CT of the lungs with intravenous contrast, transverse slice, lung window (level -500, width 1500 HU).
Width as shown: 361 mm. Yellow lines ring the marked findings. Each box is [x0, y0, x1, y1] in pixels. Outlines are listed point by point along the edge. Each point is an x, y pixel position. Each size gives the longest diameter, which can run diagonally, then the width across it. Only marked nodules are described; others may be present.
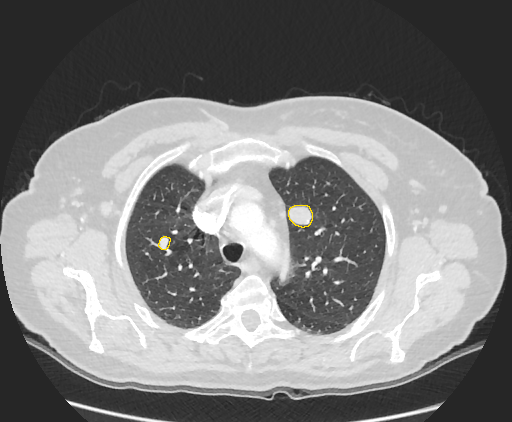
On this image: Two nodules are seen on this slice. (1) 0.8 x 0.6 cm lung nodule in the right upper zone, away from the chest wall, within [159, 237, 169, 248]. (2) 1.7 x 1.5 cm solid lung nodule in the left upper lobe, outline 291,208 289,211 290,218 296,224 303,226 309,223 311,219 311,213 308,207 295,206.
Conclusion: Two pulmonary nodules, one in each lung, the largest 1.7 cm on this slice.